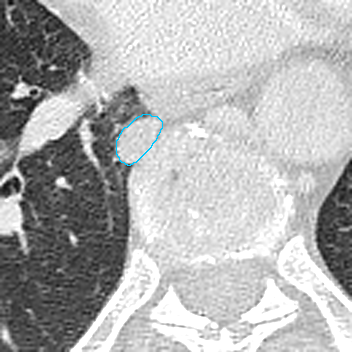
Chest CT, targeted axial image, lung window settings.
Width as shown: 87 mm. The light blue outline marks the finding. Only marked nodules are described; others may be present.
Solid nodule in the lung, about 1.4 x 0.7 cm.